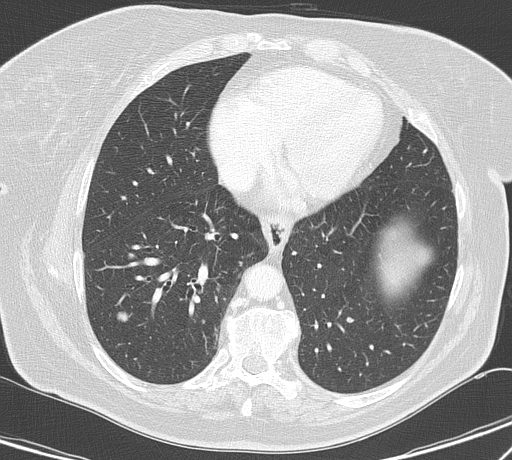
CT of the lungs, axial image, lung window settings.
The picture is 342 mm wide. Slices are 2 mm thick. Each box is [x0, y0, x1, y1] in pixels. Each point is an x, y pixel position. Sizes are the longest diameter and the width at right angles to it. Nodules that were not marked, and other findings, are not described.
This slice shows four pulmonary nodules. (1) 9 mm solid nodule in the right lower zone, posterior, within [116, 312, 128, 324]. (2) 5 mm nodule in the right lower lung, within [128, 253, 134, 259]. (3) 4 mm nodule in the right lower zone, posterior, at (203, 321). (4) Nodule, 6 x 4 mm, in the left basal zone, posteriorly, surrounded by aerated lung, within [345, 317, 354, 322].